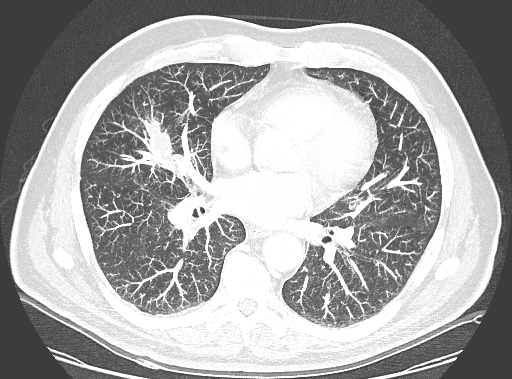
CT of the lungs, contrast-enhanced, 9 mm axial MIP, lung window.
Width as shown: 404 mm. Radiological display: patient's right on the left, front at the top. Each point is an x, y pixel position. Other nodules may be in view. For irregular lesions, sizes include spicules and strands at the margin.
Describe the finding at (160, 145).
Solid mass in the right lung, about 52 x 22 mm.